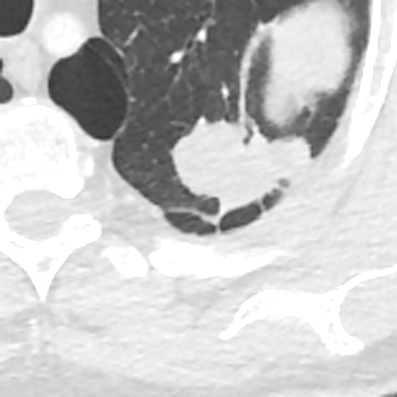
Chest CT, transverse slice, magnified, lung window.
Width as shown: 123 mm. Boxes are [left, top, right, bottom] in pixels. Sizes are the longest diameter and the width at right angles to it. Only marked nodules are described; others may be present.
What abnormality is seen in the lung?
Solid mass in the lung, about 42 by 25 mm.
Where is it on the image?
Location on the image: [177, 124, 310, 204].